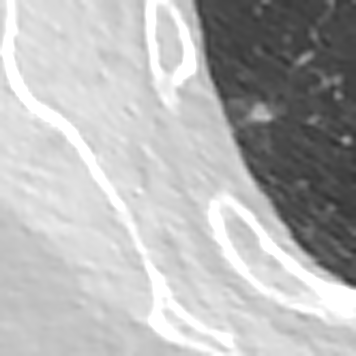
CT of the chest, magnified axial slice, lung window (level -500, width 1500 HU).
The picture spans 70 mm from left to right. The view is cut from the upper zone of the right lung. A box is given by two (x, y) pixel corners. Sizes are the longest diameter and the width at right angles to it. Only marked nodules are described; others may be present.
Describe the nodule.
This slice shows a nodule of about 0.4 x 0.2 cm in the right upper zone. This slice passes near its lower edge.
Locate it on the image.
Location on the image: (255, 107)-(273, 119).